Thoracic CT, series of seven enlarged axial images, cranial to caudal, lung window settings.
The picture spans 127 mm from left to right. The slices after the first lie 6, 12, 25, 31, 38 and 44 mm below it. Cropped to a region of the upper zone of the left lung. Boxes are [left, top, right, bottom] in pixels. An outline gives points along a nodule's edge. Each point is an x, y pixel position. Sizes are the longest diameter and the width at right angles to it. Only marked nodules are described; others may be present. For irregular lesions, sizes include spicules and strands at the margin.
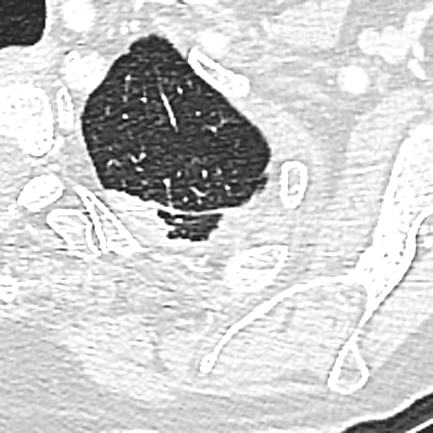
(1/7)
A band-like opacity is seen in the upper zone of the left lung; it measures about 2.9 x 0.8 cm on this slice. Outline: 108,192 123,215 155,240 175,250 184,250 190,245 190,242 178,242 170,237 170,229 151,205 126,194.
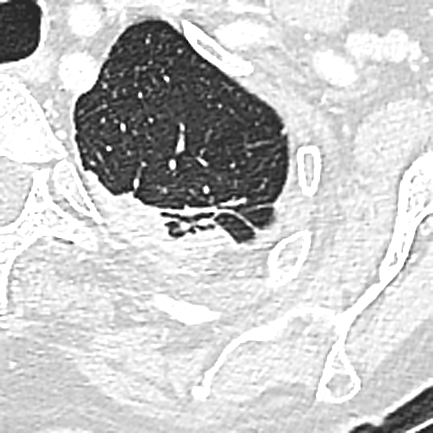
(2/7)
About 4.7 x 1.9 cm here. Its edge follows 89,174 112,227 145,260 164,272 180,269 186,256 202,245 233,242 219,228 172,237 154,208 130,196 109,193 93,173.
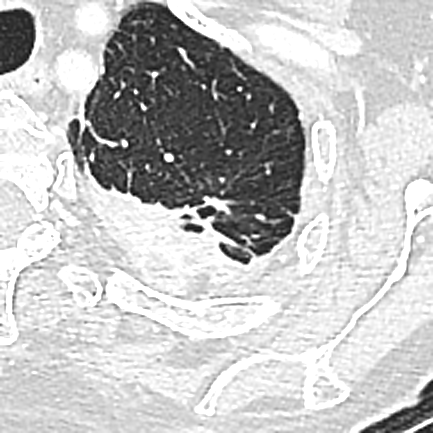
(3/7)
About 6.1 x 2.2 cm here. Outline: 80,177 82,190 114,240 142,273 185,295 209,298 249,284 266,268 267,258 240,262 228,257 208,230 189,232 181,223 180,212 139,207.
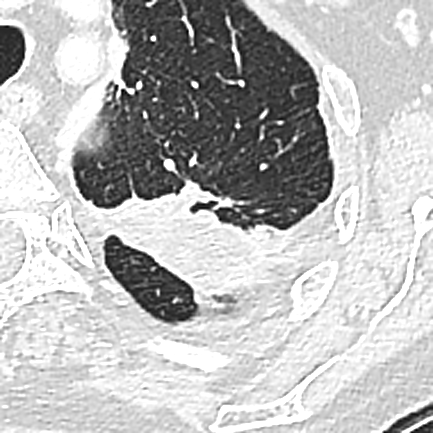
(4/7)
It measures about 6.1 x 3.5 cm on this slice. It is of uniform soft-tissue density and hides the vessels within it. Position: [89, 182, 291, 304].
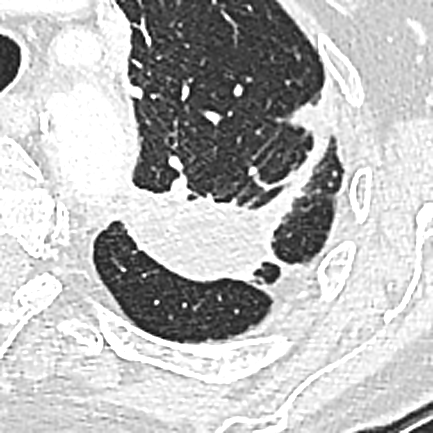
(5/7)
About 5.1 x 3.2 cm here. Position: [121, 186, 291, 282].
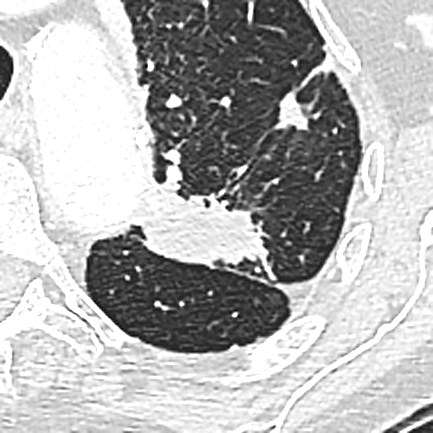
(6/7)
About 3.9 x 2.4 cm here. It lies within [139, 182, 265, 263].
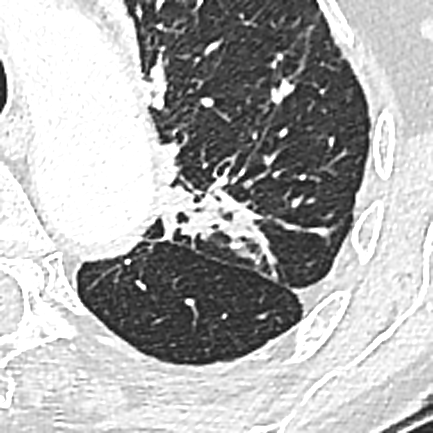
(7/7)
It measures about 3.9 x 2.2 cm on this slice. Position: [157, 146, 261, 240].
IMPRESSION: Solid lung mass in the left upper zone, up to 6.1 cm on these images.